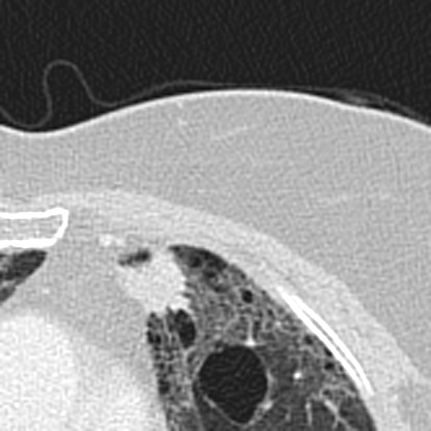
Chest CT, five magnified axial slices from top to bottom, lung window settings.
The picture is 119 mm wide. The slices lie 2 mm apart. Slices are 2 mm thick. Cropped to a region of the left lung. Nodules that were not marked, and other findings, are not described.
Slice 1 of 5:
This slice shows a solid lung nodule of about 22 by 20 mm in the left lung. It is of uniform soft-tissue density and hides the vessels within it.
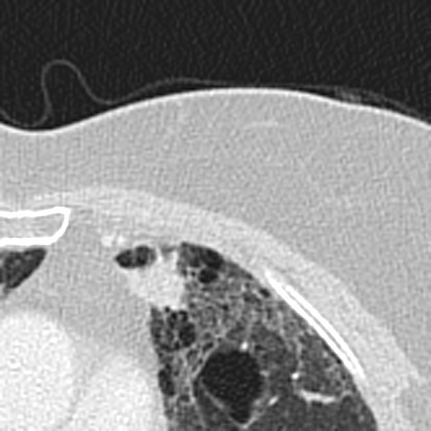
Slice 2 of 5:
At this level it is about 20 by 17 mm.
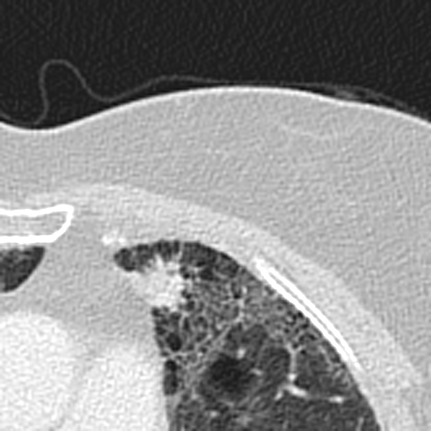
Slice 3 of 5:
At this level it is about 18 by 16 mm.
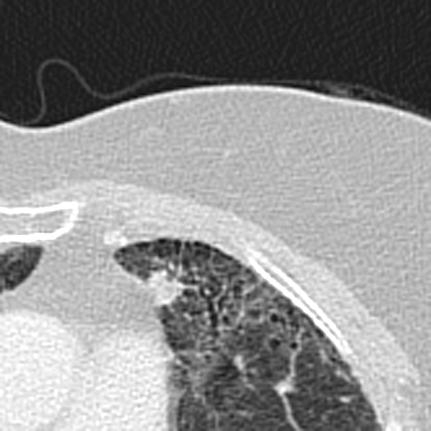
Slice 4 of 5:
The lung nodule measures about 11 by 9 mm here. It is larger on the slices above.
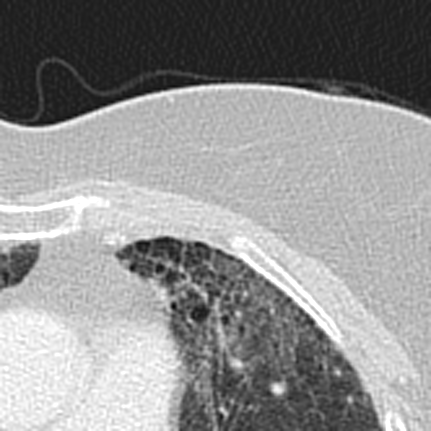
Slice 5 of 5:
The lung nodule measures about 11 by 4 mm here. This slice passes near its lower edge.
Summary: Solid lung nodule in the left lung, up to 22 mm on these images.